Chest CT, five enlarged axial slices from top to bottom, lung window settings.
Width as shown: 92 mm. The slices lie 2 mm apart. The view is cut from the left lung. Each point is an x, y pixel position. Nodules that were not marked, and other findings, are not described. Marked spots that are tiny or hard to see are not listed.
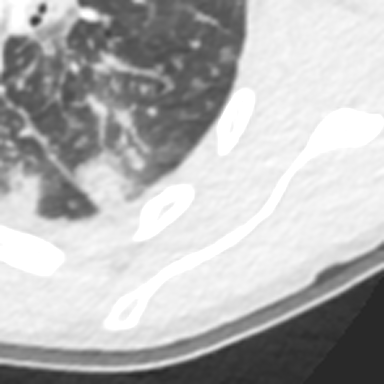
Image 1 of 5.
This slice shows two pulmonary nodules. (1) Lesion, 1.2 x 0.9 cm, in the left lung, at (24, 192). (2) Lesion, 1.5 x 1.4 cm, in the left lung, at (103, 182).
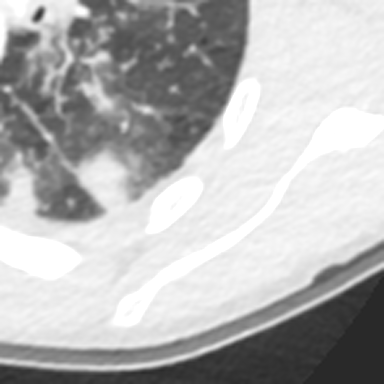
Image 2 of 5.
Lesion in the left lung, about 1.5 x 1.4 cm.
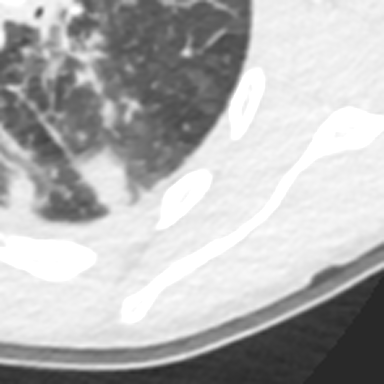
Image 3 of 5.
Lesion in the left lung, about 1.6 x 1.2 cm.
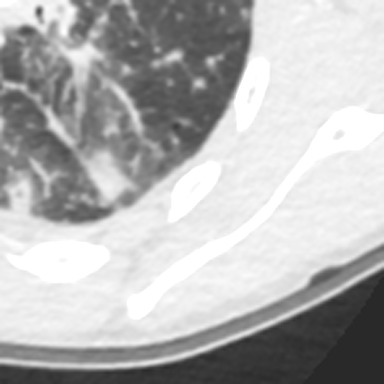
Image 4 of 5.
Two nodules are seen on this slice. (1) Lesion, 0.8 x 0.6 cm, in the left lung, at (23, 199). (2) Lesion, 1.3 x 1.2 cm, in the left lung, at (106, 174).
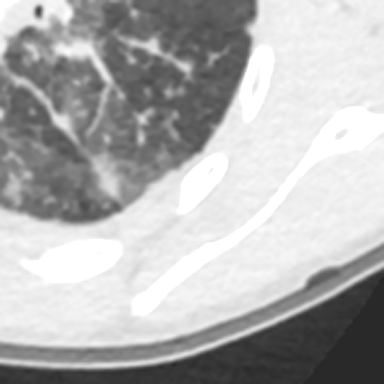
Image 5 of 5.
There are two pulmonary nodules on this slice. (1) Lesion, 0.5 x 0.4 cm, in the left lung, at (14, 189). (2) Lesion, 1.1 x 0.5 cm, in the left lung, at (108, 182).
IMPRESSION: Multiple pulmonary nodules in the left lung.